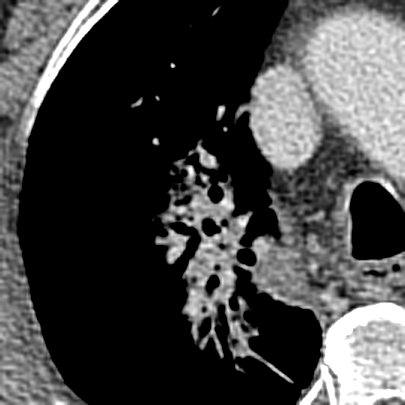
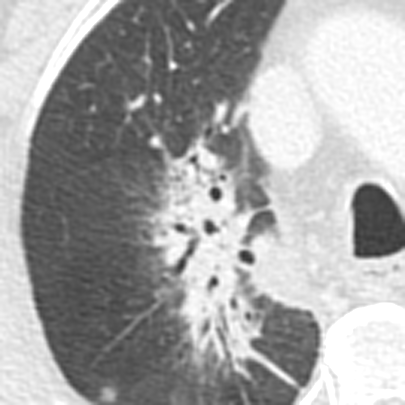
CT of the lungs, one nodule in several planes.
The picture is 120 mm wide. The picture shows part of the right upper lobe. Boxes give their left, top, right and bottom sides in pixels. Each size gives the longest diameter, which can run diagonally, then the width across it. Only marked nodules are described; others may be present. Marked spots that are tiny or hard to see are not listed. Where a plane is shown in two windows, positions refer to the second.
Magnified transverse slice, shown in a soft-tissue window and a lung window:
A solid nodule is seen in the right upper lobe, abutting the mediastinal or hilar structures; it measures about 26 by 16 mm on this slice. It is of soft-tissue attenuation, about 60 HU. Location on the image: left=256, top=242, right=318, bottom=314.
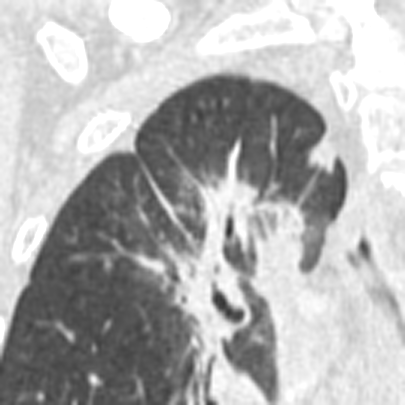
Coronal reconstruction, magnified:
Solid nodule in the right upper lobe, about 19 by 15 mm. Position: left=256, top=236, right=305, bottom=293.
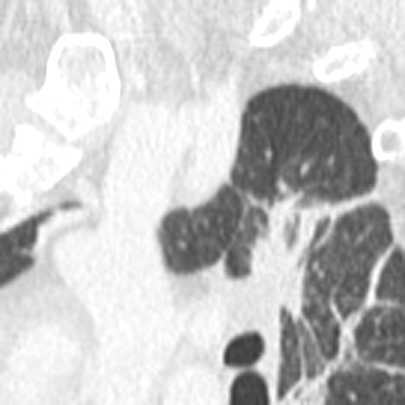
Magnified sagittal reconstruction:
A solid nodule is seen in the right upper lobe; it measures about 20 by 18 mm on this plane. It lies within left=241, top=236, right=303, bottom=293.
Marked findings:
Solid nodule in the right upper lobe, up to 26 mm on these images.